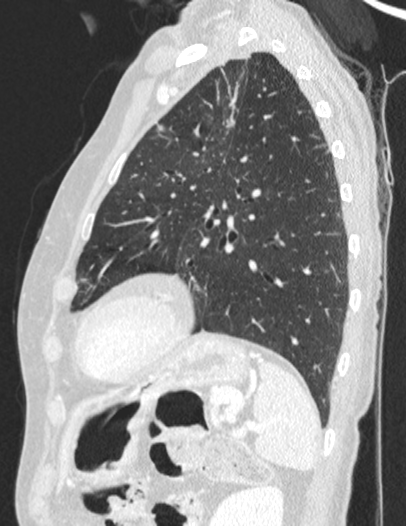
Chest CT, sagittal reconstruction, lung window settings.
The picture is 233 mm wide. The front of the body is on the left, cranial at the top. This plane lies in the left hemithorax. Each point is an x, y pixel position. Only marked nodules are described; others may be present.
{"findings": "There is a pulmonary nodule in the left upper lobe, anteriorly, measuring about 4 mm.", "position": "It lies at (160, 127)."}